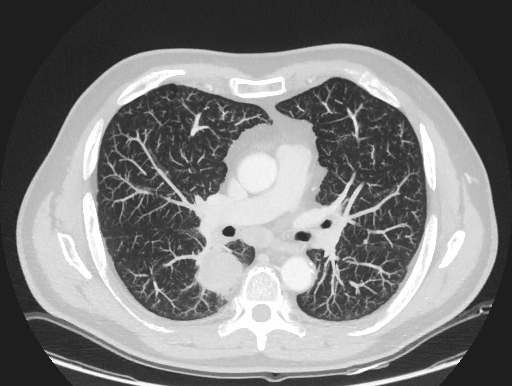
Chest CT, contrast-enhanced, 9 mm axial MIP, lung window.
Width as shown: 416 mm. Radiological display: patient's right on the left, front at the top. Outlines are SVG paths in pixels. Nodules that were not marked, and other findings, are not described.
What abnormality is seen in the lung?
There is a solid lung mass in the right mid zone, posterior, measuring about 4.7 x 4.1 cm.
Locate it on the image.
Its edge follows M208 244L195 255V265L199 266L195 280L210 292H215L224 298L230 297L231 290L241 278L243 264L221 245Z.